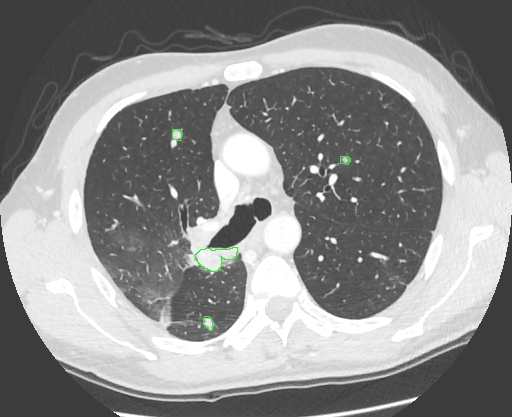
Thoracic CT with intravenous contrast, axial image, lung window settings.
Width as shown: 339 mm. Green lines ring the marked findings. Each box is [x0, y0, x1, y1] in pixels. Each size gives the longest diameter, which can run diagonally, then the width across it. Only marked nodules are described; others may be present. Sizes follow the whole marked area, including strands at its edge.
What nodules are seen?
This slice shows at least four nodules. (1) 7 mm pulmonary nodule in the right lung, anteriorly, within [173, 130, 181, 139]. (2) Pulmonary nodule, 9 by 5 mm, in the right lung, posterior, within [204, 317, 211, 329]. (3) 28 by 16 mm irregular nodule or cluster of touching nodules in the right upper zone, posteriorly, within [196, 248, 236, 270]. (4) 6 mm pulmonary nodule in the left lung, within [341, 157, 349, 163].